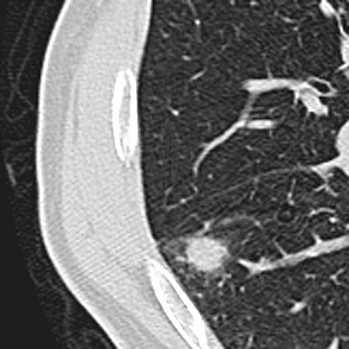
Chest CT, series of five enlarged axial images, cranial to caudal, lung window settings.
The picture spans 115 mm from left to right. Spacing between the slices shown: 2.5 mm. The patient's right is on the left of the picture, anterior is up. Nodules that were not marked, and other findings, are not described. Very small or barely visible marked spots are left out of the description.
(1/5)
There is a solid nodule in the lung, measuring about 1.7 x 1.2 cm.
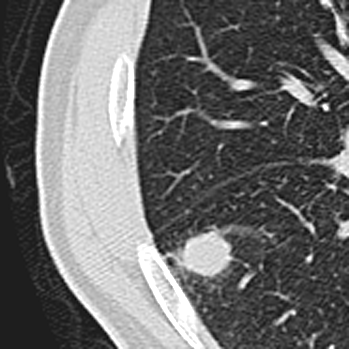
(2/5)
This slice shows a solid nodule of about 1.8 x 1.5 cm in the lung.
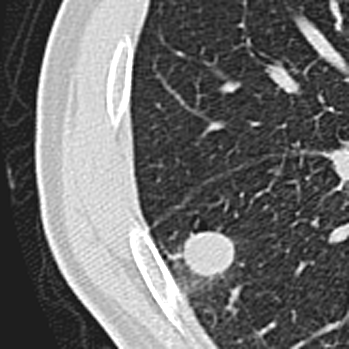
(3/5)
A solid nodule is seen in the lung; it measures about 1.7 x 1.5 cm on this slice. It is of uniform soft-tissue density and hides the vessels within it.
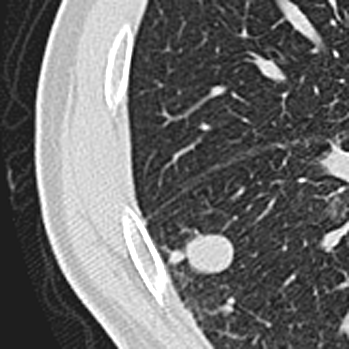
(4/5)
There is a solid nodule in the lung, measuring about 2.2 x 1.4 cm.
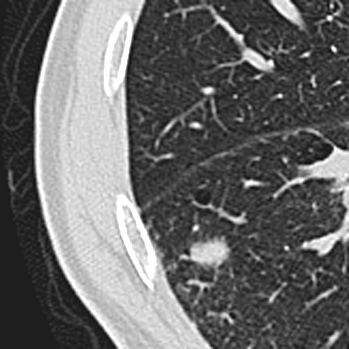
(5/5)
A solid nodule is seen in the lung; it measures about 1.6 x 1.0 cm on this slice.
Summary: Solid nodule in the lung, up to 2.2 cm on these images.